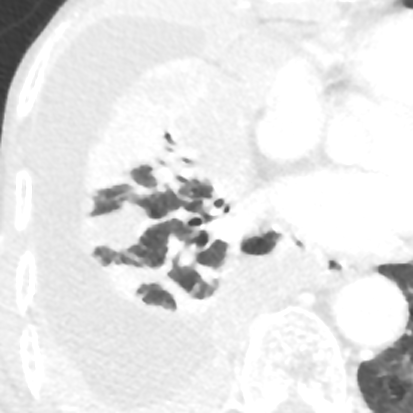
CT of the chest, enlarged axial slice, lung window settings.
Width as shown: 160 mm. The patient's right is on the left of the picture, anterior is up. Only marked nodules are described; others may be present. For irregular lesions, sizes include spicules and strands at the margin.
Findings: A solid lesion is seen in the lung; it measures about 48 x 25 mm on this slice.